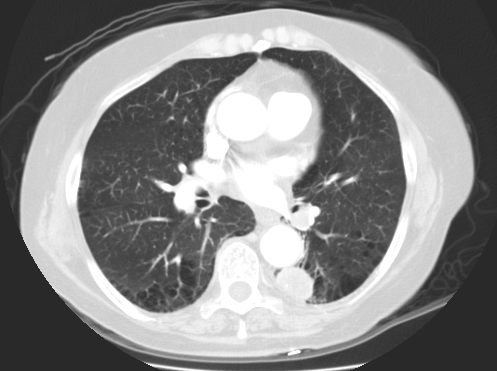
CT of the chest, an overview slice, then enlarged views.
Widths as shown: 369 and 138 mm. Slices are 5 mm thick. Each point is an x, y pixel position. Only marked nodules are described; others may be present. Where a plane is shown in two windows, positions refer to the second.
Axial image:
A solid nodule is seen in the mid zone of the left lung, posterior; it measures about 29 by 20 mm on this slice. It lies at (295, 280).
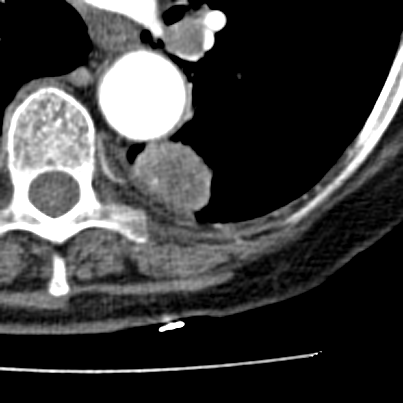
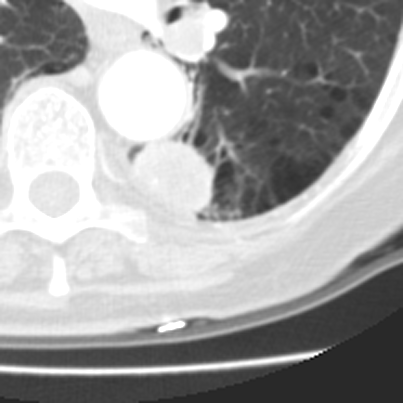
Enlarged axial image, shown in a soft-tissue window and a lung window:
The nodule measures about 29 by 20 mm here. It is of soft-tissue attenuation, about 50 HU.
Conclusion: Solid nodule in the mid zone of the left lung, up to 29 mm on these images.